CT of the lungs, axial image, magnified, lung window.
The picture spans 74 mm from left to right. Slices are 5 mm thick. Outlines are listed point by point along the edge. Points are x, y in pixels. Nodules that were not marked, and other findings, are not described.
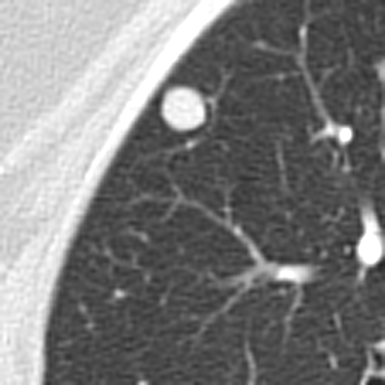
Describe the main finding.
Nodule in the lung, peripheral, about 10 by 9 mm.
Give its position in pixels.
Outline: 183,85 164,100 164,114 181,134 198,132 207,119 207,101 199,89.